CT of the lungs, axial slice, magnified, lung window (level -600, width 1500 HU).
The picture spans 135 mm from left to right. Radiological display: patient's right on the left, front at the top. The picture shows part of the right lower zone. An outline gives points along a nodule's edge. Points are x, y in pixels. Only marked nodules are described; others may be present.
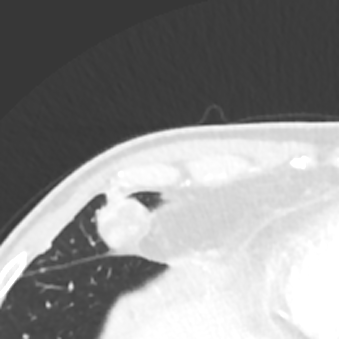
- Findings: A solid nodule is seen in the right lower zone; it measures about 2.0 x 1.9 cm on this slice.
- Position: Its outline runs through (136, 201) (115, 200) (101, 209) (101, 231) (111, 244) (119, 248) (133, 244) (145, 227) (147, 212).